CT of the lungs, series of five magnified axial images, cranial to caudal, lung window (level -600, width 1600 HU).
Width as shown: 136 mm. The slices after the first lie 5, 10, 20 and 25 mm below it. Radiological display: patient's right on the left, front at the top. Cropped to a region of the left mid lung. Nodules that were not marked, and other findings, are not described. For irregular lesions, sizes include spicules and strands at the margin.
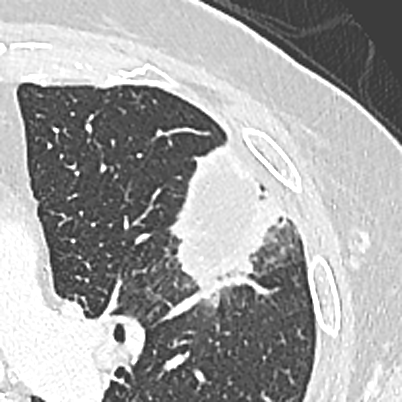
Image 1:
Solid mass in the left mid zone, about 5.2 x 3.9 cm.
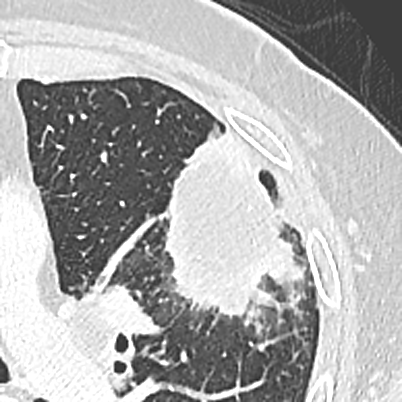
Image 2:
A solid mass is seen in the mid zone of the left lung; it measures about 7.4 x 4.7 cm on this slice.
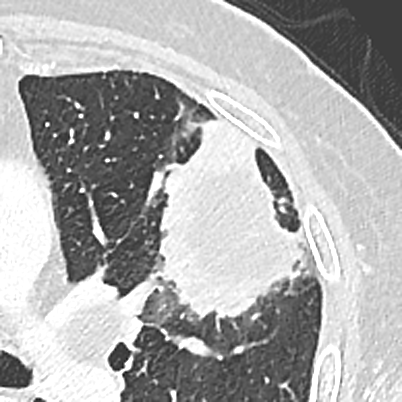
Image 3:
A solid mass is seen in the left mid lung; it measures about 6.8 x 5.4 cm on this slice.
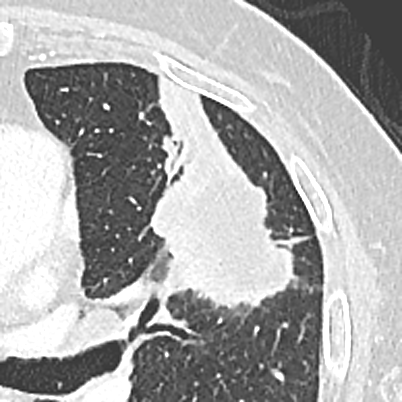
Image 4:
There is a solid mass in the left mid zone, measuring about 8.5 x 4.9 cm.
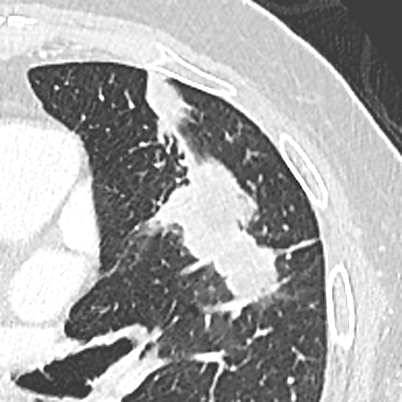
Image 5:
This slice shows a solid mass of about 8.9 x 4.1 cm in the left mid zone.
Conclusion: Solid mass in the left mid lung, up to 8.9 cm on these images.